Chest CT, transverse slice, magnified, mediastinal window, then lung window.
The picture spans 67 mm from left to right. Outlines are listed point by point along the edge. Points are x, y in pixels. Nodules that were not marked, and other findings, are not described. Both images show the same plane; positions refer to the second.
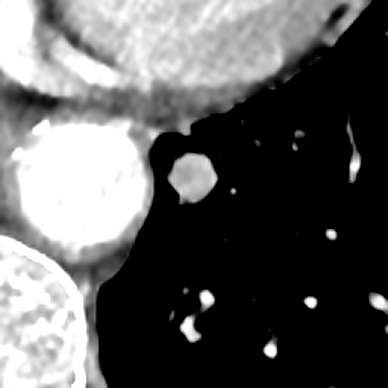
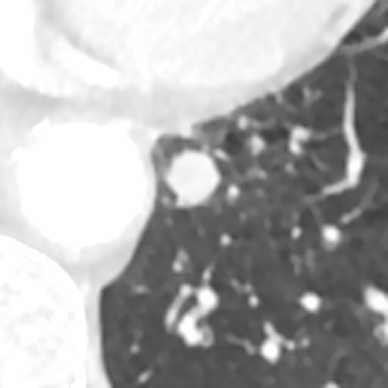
Solid nodule in the lung, about 9 mm. It is of uniform soft-tissue density and hides the vessels within it. Its edge follows 201,155 177,164 168,179 183,199 192,202 210,196 217,186 214,165.